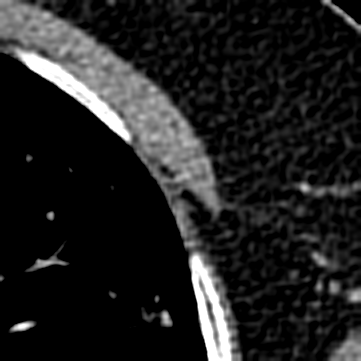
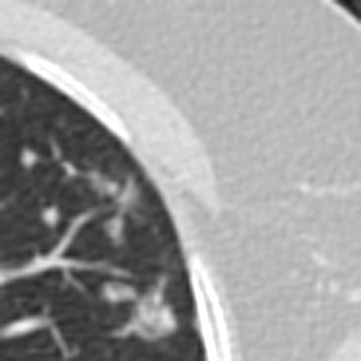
CT of the lungs, several views of one nodule.
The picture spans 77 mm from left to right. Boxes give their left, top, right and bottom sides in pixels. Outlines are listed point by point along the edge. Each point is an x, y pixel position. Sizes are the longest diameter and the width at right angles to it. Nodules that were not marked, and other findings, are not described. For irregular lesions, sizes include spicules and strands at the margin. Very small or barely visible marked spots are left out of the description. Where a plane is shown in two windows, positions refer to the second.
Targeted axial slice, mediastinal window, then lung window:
At least five nodules are seen on this slice. (1) 4 mm nodule, within left=24, top=151, right=35, bottom=169. (2) Nodule, 5 mm, away from the chest wall, outline (45, 211) (41, 219) (44, 227) (62, 228) (61, 214) (54, 208). (3) Irregular nodule or cluster of touching nodules, 13 by 9 mm, peripheral, outline (88, 176) (101, 197) (122, 203) (124, 216) (142, 198) (133, 177) (121, 194) (117, 183) (104, 182) (97, 172). (4) Nodule, 7 by 4 mm, peripheral, within left=105, top=218, right=126, bottom=249. (5) 18 by 14 mm irregular nodule or cluster of touching nodules, subpleural, outline (106, 284) (105, 300) (139, 308) (135, 326) (143, 339) (160, 340) (177, 331) (169, 307) (163, 303) (168, 278) (144, 297) (136, 297) (124, 286).
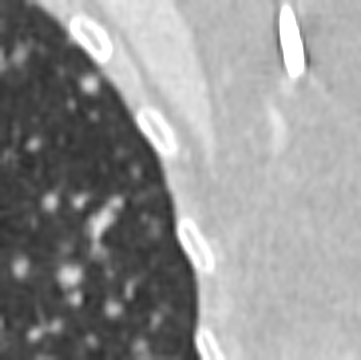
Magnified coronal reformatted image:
At least five nodules are seen on this plane. (1) 4 mm nodule, within left=13, top=47, right=27, bottom=60. (2) 4 mm nodule, within left=12, top=257, right=27, bottom=275. (3) 5 mm nodule, within left=42, top=192, right=61, bottom=209. (4) Nodule, 5 mm, within left=84, top=70, right=100, bottom=92. (5) 11 by 5 mm nodule, outline (120, 197) (88, 222) (89, 237) (104, 237) (123, 210).
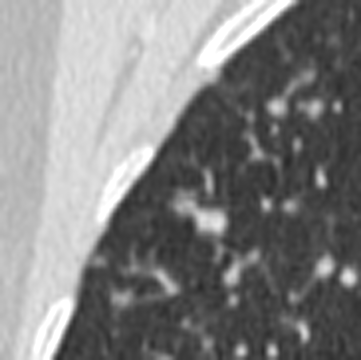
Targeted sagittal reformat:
This plane shows at least three nodules. (1) Nodule, 14 by 6 mm, outline (179, 199) (178, 211) (191, 214) (202, 233) (230, 235) (230, 222) (223, 212) (200, 205) (193, 196). (2) 3 mm nodule, within left=312, top=100, right=321, bottom=115. (3) Nodule, 6 by 4 mm, within left=315, top=253, right=336, bottom=275.
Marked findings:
Multiple pulmonary nodules.